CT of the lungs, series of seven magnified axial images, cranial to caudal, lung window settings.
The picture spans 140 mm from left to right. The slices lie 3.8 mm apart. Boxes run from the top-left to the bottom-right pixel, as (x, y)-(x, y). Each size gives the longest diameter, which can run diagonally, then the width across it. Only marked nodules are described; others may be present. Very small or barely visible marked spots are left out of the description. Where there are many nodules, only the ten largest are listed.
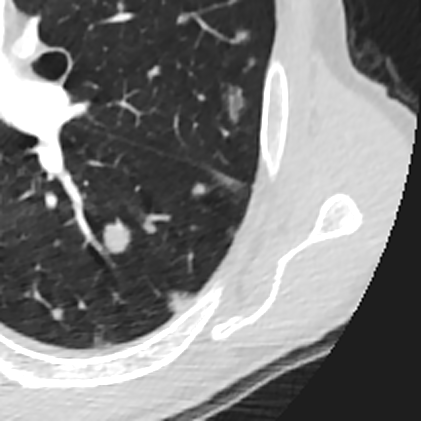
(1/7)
This slice shows at least 11 nodules. (1) Nodule, 5 mm, peripheral, within (51, 306)-(65, 319). (2) Nodule, 4 mm, within (78, 300)-(87, 309). (3) Nodule, 12 by 10 mm, away from the chest wall, within (103, 219)-(130, 254). (4) Nodule, 5 mm, surrounded by aerated lung, within (144, 222)-(157, 235). (5) 5 mm nodule, surrounded by aerated lung, within (147, 66)-(159, 77). (6) 11 by 8 mm nodule, against the costal pleura, within (168, 290)-(195, 313). (7) 5 mm nodule, away from the chest wall, within (177, 12)-(188, 24). (8) 7 by 5 mm solid nodule, within (189, 183)-(206, 200). (9) 13 by 7 mm nodule, within (226, 88)-(245, 126). (10) 6 by 3 mm nodule, subpleural, within (234, 31)-(250, 40).
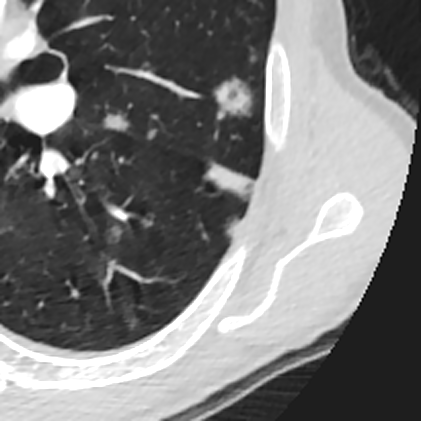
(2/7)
This slice shows at least seven nodules. (1) 4 mm nodule, within (111, 226)-(120, 235). (2) Nodule, 8 by 5 mm, within (105, 115)-(128, 132). (3) Nodule, 4 mm, away from the chest wall, within (149, 130)-(157, 141). (4) 20 by 11 mm solid nodule, within (203, 161)-(254, 202). (5) 7 by 4 mm nodule, abutting the pleura, within (224, 218)-(239, 238). (6) Nodule, 16 by 16 mm, subpleural, within (212, 78)-(252, 120). (7) 6 by 3 mm irregular nodule or cluster of touching nodules, close to the pleura, within (251, 47)-(258, 64).
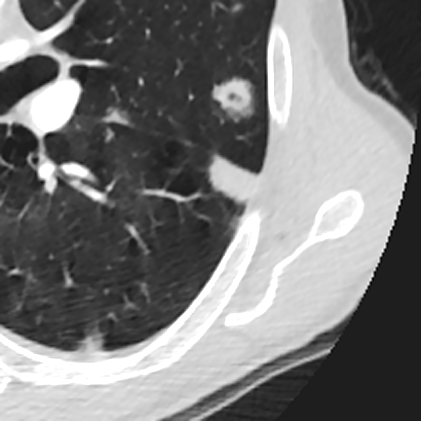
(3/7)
This slice shows at least four nodules. (1) Nodule, 10 by 9 mm, abutting the pleura, within (78, 327)-(104, 352). (2) 14 by 10 mm cluster of touching nodules or irregular nodule, away from the chest wall, within (102, 109)-(132, 144). (3) Solid nodule, 20 by 15 mm, within (209, 154)-(256, 204). (4) 17 by 15 mm nodule, peripheral, within (212, 78)-(256, 122).
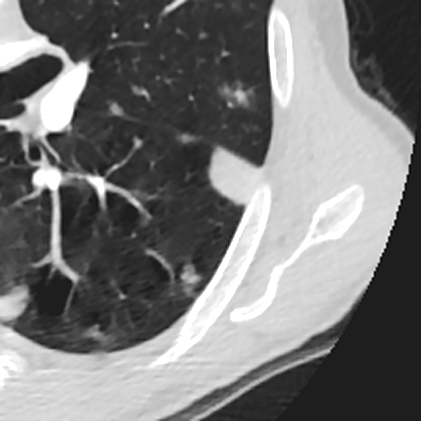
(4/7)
This slice shows at least six nodules. (1) Nodule, 6 mm, within (86, 325)-(102, 341). (2) 6 by 4 mm nodule, within (111, 101)-(124, 116). (3) 5 mm nodule, surrounded by aerated lung, within (181, 133)-(196, 143). (4) Nodule, 11 by 8 mm, within (179, 263)-(202, 296). (5) 21 by 18 mm solid nodule, abutting the pleura, within (209, 145)-(262, 202). (6) 10 by 9 mm cluster of touching nodules or irregular nodule, within (224, 82)-(254, 107).
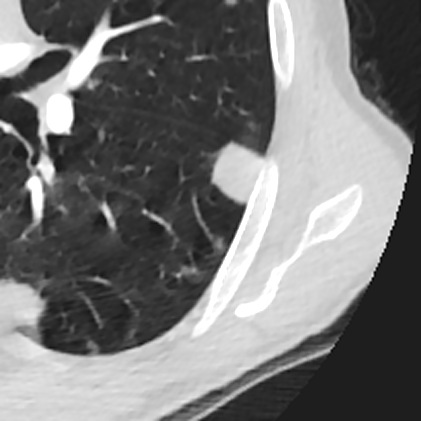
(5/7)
At least four nodules are seen on this slice. (1) Nodule, 10 by 6 mm, surrounded by aerated lung, within (37, 154)-(57, 184). (2) Nodule, 6 by 4 mm, within (183, 265)-(198, 276). (3) 4 mm nodule, within (214, 238)-(223, 250). (4) Solid nodule, 22 by 19 mm, against the costal pleura, within (212, 142)-(264, 204).
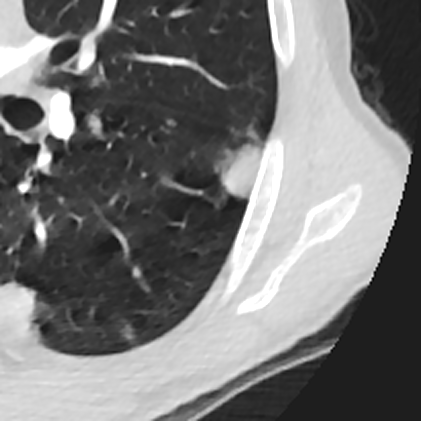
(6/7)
At least four nodules are seen on this slice. (1) 9 by 6 mm nodule, within (86, 114)-(103, 137). (2) Nodule, 6 mm, within (121, 323)-(135, 340). (3) Nodule, 4 by 2 mm, surrounded by aerated lung, within (167, 121)-(178, 126). (4) Solid nodule, 19 by 15 mm, in contact with the chest wall pleura, within (216, 144)-(262, 197).
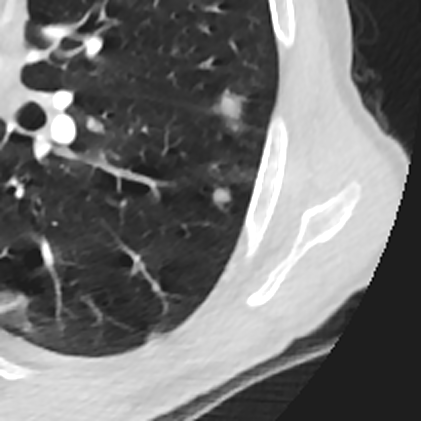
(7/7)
Three nodules are seen on this slice. (1) 8 by 5 mm nodule, within (88, 115)-(104, 132). (2) 7 mm solid nodule, within (214, 184)-(231, 204). (3) 15 by 9 mm solid nodule, within (220, 90)-(243, 132).
IMPRESSION: Multiple pulmonary nodules.